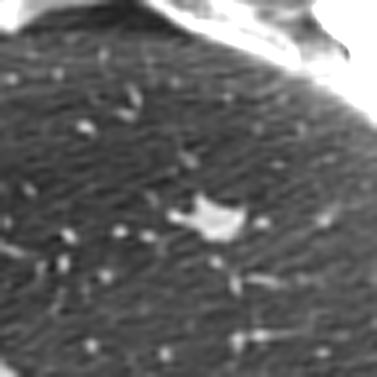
CT of the lungs, axial slice, magnified, lung window.
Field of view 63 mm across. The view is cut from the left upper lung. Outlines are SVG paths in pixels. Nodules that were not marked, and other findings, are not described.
On this image: Lobulated or irregular solid nodule in the upper zone of the left lung, surrounded by aerated lung, about 1.1 x 0.9 cm. It is of uniform soft-tissue density and hides the vessels within it. Its edge follows M202 194L187 226L213 245L241 237L250 222L249 210L227 209Z.
IMPRESSION: 1.1 cm solid nodule in the upper zone of the left lung.